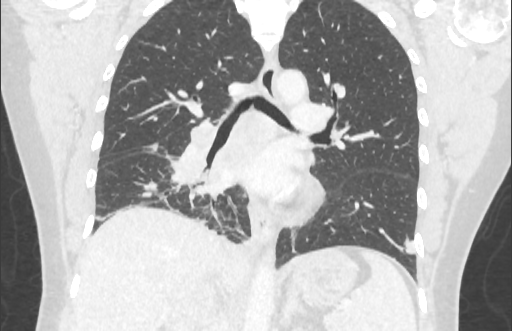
Chest CT, coronal reconstruction, lung window (level -600, width 1600 HU).
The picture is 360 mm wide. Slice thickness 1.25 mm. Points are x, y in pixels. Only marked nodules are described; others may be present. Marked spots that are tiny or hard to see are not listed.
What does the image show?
Solid pulmonary nodule in the left lung, about 1.1 x 1.0 cm.
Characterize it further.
It is of uniform soft-tissue density and hides the vessels within it.
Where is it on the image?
Position: (409, 247).